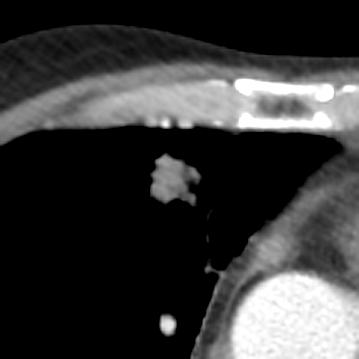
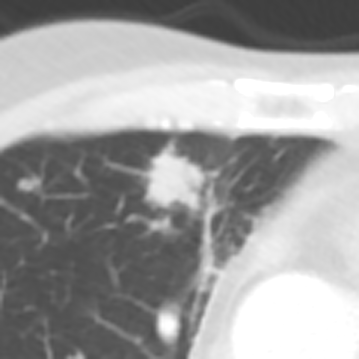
Chest CT, magnified axial slice, shown in a soft-tissue window and a lung window.
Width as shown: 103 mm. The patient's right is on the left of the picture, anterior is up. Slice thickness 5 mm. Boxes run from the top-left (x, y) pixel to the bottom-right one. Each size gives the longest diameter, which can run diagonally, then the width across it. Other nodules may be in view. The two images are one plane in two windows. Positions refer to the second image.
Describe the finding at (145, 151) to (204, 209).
Solid nodule in the lung, close to the pleura, about 1.9 x 1.9 cm. It is of uniform soft-tissue density and hides the vessels within it. Distance to the pleura is about 6 mm.
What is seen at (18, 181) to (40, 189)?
Nodule, about 0.6 x 0.3 cm.